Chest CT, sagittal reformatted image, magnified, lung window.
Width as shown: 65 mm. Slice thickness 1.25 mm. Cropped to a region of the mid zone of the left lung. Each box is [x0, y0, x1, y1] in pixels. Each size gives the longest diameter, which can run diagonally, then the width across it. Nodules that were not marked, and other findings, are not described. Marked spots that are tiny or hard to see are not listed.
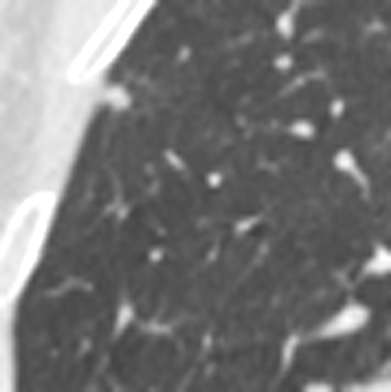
On this image: This plane shows a solid pulmonary nodule of about 5 mm in the left mid lung. Location on the image: [107, 90, 136, 108].